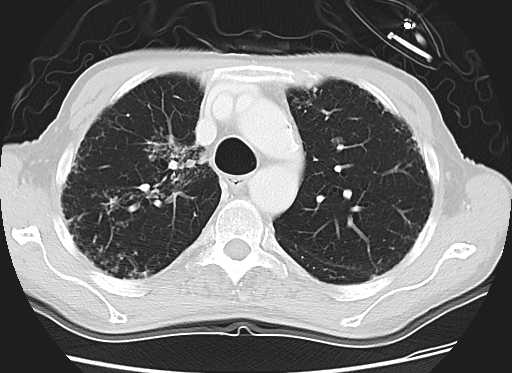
CT of the lungs, seven axial slices from top to bottom, lung window (level -450, width 1500 HU).
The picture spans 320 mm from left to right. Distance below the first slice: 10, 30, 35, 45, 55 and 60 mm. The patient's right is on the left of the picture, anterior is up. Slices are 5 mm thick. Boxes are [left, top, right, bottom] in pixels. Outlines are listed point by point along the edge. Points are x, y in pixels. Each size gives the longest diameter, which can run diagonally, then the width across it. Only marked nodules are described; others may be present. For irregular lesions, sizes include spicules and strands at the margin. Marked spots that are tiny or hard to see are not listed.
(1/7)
At least two lesions are seen on this slice. (1) 31 by 22 mm group of merging nodules or irregular mass in the upper zone of the right lung, outline 161,143 172,153 172,160 167,165 169,169 191,168 208,159 208,152 202,151 197,160 180,163 184,155 194,147 184,147 172,133. (2) Nodule, 8 by 5 mm, in the upper zone of the left lung, surrounded by aerated lung, within [331, 137, 344, 144].
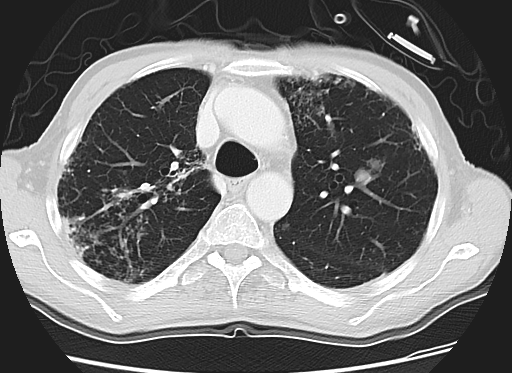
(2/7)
At least five nodules are seen on this slice. (1) 28 by 15 mm irregular nodule or cluster of touching nodules in the right upper lung, posteriorly, outline 63,218 63,224 76,252 81,257 83,257 89,245 80,243 72,237 72,233 75,230 76,224 83,217 83,215 71,218. (2) 15 by 7 mm nodule in the upper zone of the right lung, within [115, 190, 137, 202]. (3) Nodule, 6 mm, in the left upper lung, within [282, 223, 290, 231]. (4) Nodule, 11 by 10 mm, in the left upper lobe, within [354, 169, 370, 184]. (5) 9 by 7 mm nodule in the left upper lobe, within [369, 159, 380, 171].
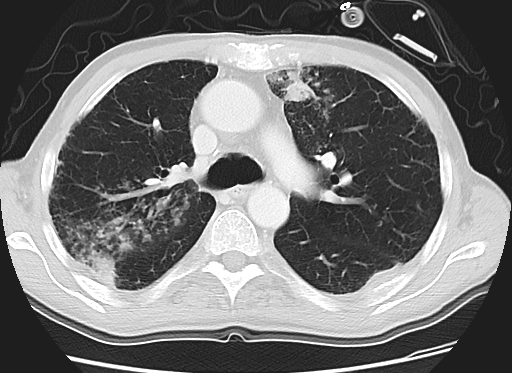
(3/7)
At least three lesions are seen on this slice. (1) 38 by 20 mm lesion in the right upper lung, posteriorly, in contact with the chest wall pleura, within [70, 243, 116, 288]. (2) 19 by 11 mm cluster of touching nodules or irregular nodule in the upper zone of the right lung, posteriorly, in contact with the chest wall pleura, within [130, 220, 151, 243]. (3) Irregular nodule or cluster of touching nodules, 29 by 23 mm, in the left upper lobe, anterior, within [268, 67, 309, 101].
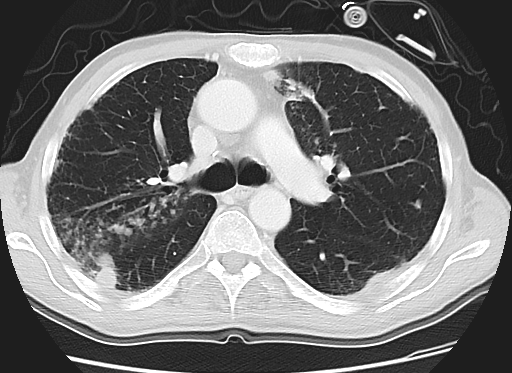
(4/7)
At least three lesions are seen on this slice. (1) Irregular mass or group of merging nodules, 72 by 45 mm, in the right upper lung, posterior, within [69, 209, 176, 287]. (2) 34 by 13 mm group of merging nodules or irregular mass in the left upper lobe, anterior, within [266, 71, 314, 99]. (3) 6 mm nodule in the left lung, at (418, 203).
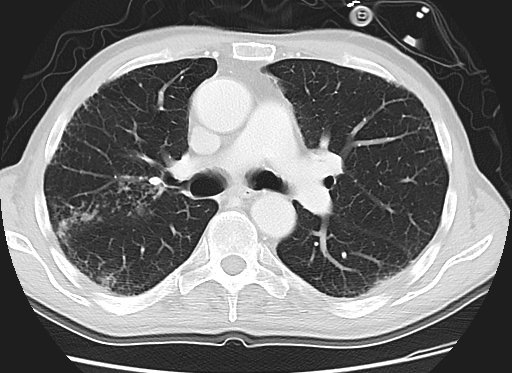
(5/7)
At least two lesions are seen on this slice. (1) Group of merging nodules or irregular mass, 31 by 18 mm, in the right mid lung, within [55, 210, 102, 247]. (2) Nodule, 5 by 3 mm, in the right mid zone, away from the chest wall, at (97, 206).
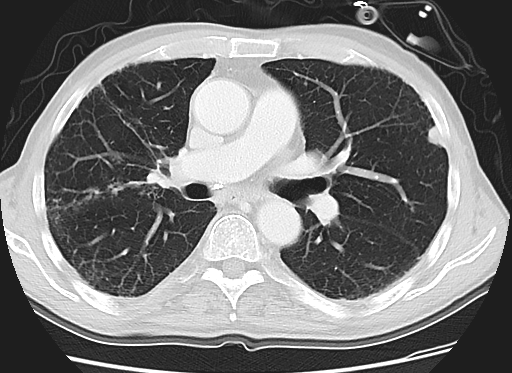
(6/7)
This slice shows at least two nodules. (1) Cluster of touching nodules or irregular nodule, 12 by 8 mm, in the right mid zone, away from the chest wall, within [107, 183, 125, 194]. (2) Nodule, 17 by 10 mm, in the left mid zone, abutting the pleura, within [425, 124, 445, 148].
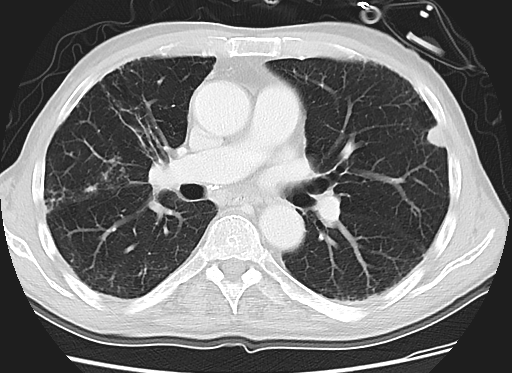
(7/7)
This slice shows four pulmonary nodules. (1) Nodule, 9 by 4 mm, in the mid zone of the right lung, away from the chest wall, within [85, 183, 97, 191]. (2) 4 mm nodule in the right mid lung, away from the chest wall, at (106, 175). (3) Nodule, 6 by 4 mm, in the mid zone of the right lung, away from the chest wall, within [107, 157, 115, 164]. (4) Nodule, 16 by 10 mm, in the left mid lung, in contact with the chest wall pleura, within [426, 125, 446, 148].
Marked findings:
These slices show multiple lesions in both lungs.